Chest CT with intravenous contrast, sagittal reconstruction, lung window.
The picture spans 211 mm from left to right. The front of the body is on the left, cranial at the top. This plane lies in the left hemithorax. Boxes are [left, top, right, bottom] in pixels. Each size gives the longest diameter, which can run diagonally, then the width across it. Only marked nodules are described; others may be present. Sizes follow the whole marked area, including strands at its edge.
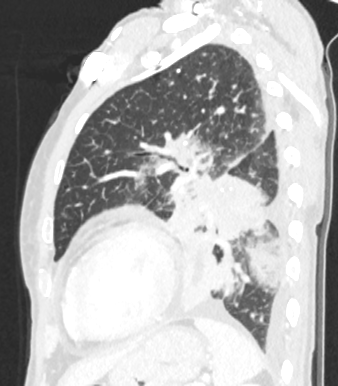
There is a group of merging nodules or irregular mass in the left lung, posterior, measuring about 8.8 x 8.7 cm. Location on the image: [169, 175, 286, 300].